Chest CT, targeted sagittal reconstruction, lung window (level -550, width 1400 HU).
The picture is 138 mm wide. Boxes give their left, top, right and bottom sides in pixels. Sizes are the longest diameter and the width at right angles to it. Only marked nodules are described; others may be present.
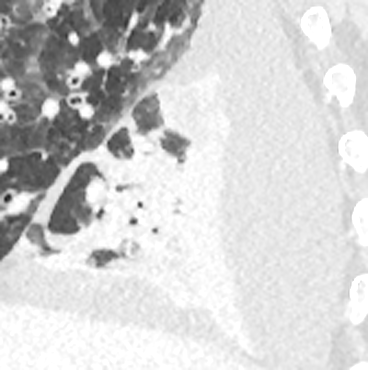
- Findings: Solid mass in the lung, about 32 x 22 mm.
- Position: It lies within left=158, top=88, right=231, bottom=143.